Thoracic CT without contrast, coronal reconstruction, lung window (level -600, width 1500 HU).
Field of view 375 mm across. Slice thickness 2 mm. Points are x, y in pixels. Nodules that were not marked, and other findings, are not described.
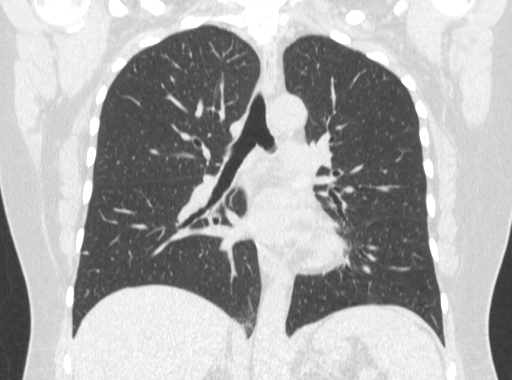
- Findings: This plane shows a nodule of about 0.4 x 0.4 cm in the right lower zone.
- Position: (86, 252).